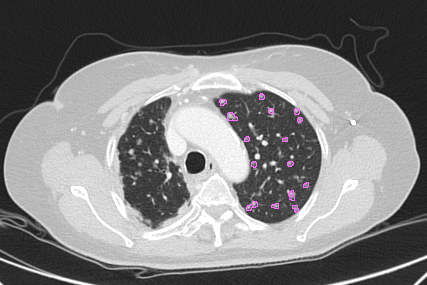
CT of the chest with intravenous contrast, axial slice, lung window (level -450, width 1500 HU).
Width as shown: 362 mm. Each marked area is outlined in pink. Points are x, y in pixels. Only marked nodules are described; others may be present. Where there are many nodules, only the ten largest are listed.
Numerous pulmonary nodules are seen on this slice. (1) Pulmonary nodule, 5 mm, anteriorly, close to the pleura, at (222, 101). (2) 8 x 5 mm pulmonary nodule, anteriorly, at (230, 116). (3) Cluster of touching nodules or irregular nodule, 9 x 4 mm, in the left upper zone, posterior, at (254, 203). (4) 4 mm pulmonary nodule in the upper zone of the left lung, at (253, 164). (5) Pulmonary nodule, 4 mm, in the left upper lung, anteriorly, peripheral, at (261, 96). (6) Pulmonary nodule, 5 x 3 mm, in the upper zone of the left lung, posterior, at (276, 206). (7) Pulmonary nodule, 4 mm, in the left upper zone, surrounded by aerated lung, at (290, 163). (8) Irregular nodule or cluster of touching nodules, 7 x 3 mm, in the left upper lung, posteriorly, close to the pleura, at (290, 194). (9) 5 x 3 mm cluster of touching nodules or irregular nodule in the left upper zone, posterior, at (296, 209). (10) Pulmonary nodule, 4 mm, in the upper zone of the left lung, anteriorly, at (296, 111).